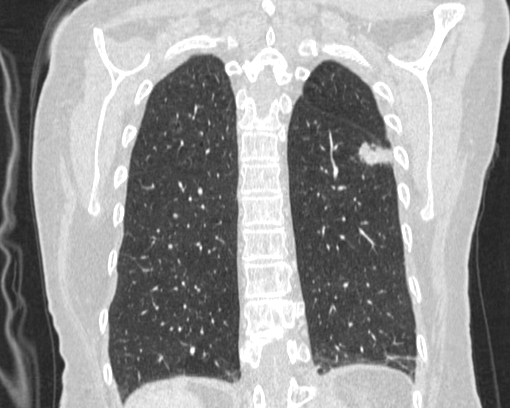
Chest CT with intravenous contrast, coronal reformatted image, lung window.
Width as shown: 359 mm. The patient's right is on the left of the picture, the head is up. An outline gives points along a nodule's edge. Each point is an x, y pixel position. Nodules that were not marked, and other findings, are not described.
Description: Irregular solid lung nodule in the left lung, about 26 by 18 mm. It is of uniform soft-tissue density and hides the vessels within it. Outline: 362,143 359,148 359,158 369,165 380,162 387,167 391,166 391,152 386,152 383,149 375,149 374,146 371,148 367,142.
Summary: 26 mm solid lung nodule in the left lung.